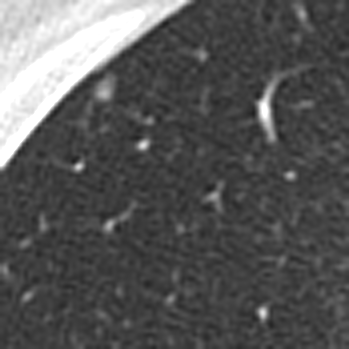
CT of the lungs, three enlarged axial slices from top to bottom, lung window settings.
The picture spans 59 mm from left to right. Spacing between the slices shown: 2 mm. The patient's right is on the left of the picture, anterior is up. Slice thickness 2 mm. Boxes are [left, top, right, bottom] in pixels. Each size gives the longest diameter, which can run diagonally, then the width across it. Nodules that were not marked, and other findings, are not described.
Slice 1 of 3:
This slice shows a nodule of about 5 mm in the lung, close to the pleura. Location on the image: [96, 76, 119, 103].
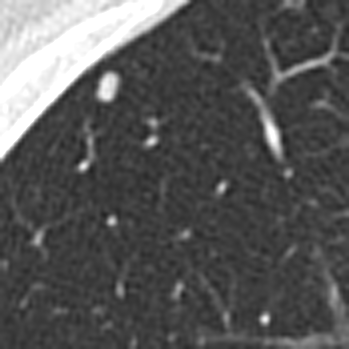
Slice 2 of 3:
A nodule is seen in the lung, close to the pleura; it measures about 6 by 4 mm on this slice. Location on the image: [100, 72, 119, 103].
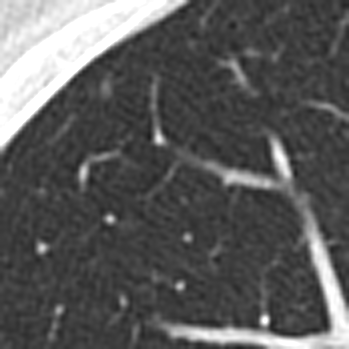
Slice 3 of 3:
Nodule in the lung, about 4 mm. Position: [100, 76, 115, 99].
Conclusion: Nodule in the lung. It is 6 by 4 mm at its widest and spans 5 mm craniocaudally.